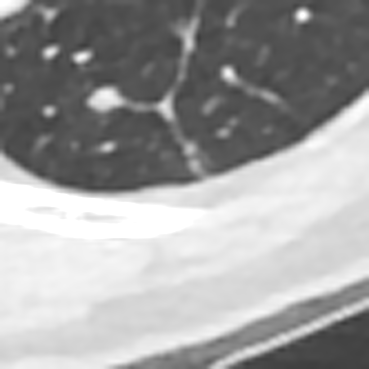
CT of the chest, targeted transverse slice, lung window (level -600, width 1500 HU).
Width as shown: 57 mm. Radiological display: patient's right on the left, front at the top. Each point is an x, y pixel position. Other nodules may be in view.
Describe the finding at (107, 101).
Nodule, about 0.7 x 0.5 cm.